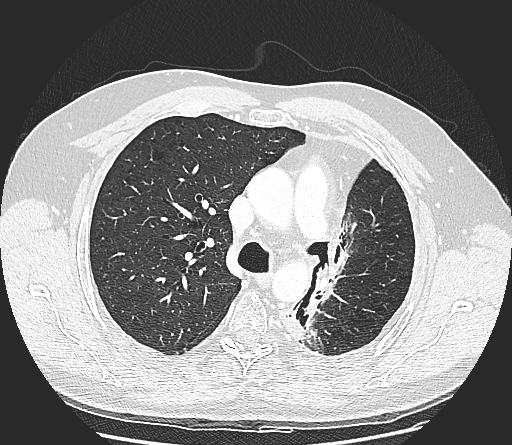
Thoracic CT with intravenous contrast, three axial slices from top to bottom, lung window (level -550, width 1400 HU).
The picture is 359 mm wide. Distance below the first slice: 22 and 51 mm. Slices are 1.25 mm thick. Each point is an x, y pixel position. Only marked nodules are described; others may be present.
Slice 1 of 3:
No nodule is recorded at this level.
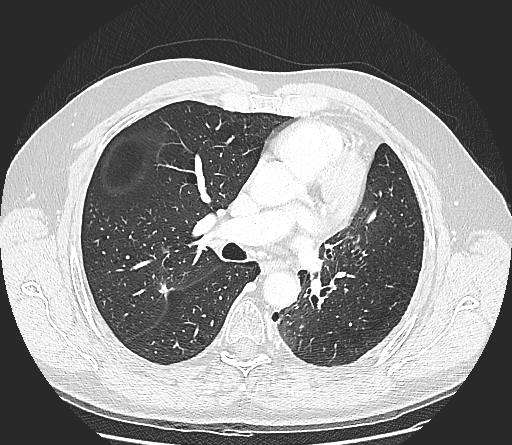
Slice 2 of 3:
This slice shows a solid nodule of about 6 by 4 mm in the right mid lung, posterior. Position: (164, 289).
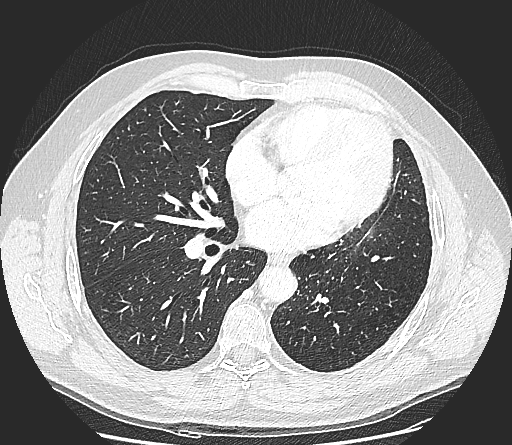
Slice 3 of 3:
No marked nodule on this slice.
Impression: Nodule in the mid zone of the right lung, up to 6 mm on these images.